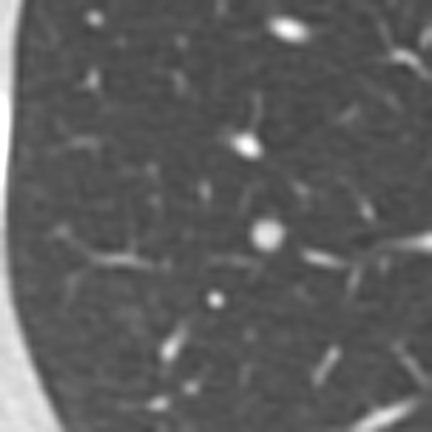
CT of the lungs, targeted axial image, lung window settings.
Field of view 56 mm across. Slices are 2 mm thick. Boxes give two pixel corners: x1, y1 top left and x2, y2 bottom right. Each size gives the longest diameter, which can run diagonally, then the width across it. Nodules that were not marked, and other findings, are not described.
This slice shows a nodule of about 5 mm in the lung, away from the chest wall. Its bounding box is x1=256 y1=222 x2=289 y2=258.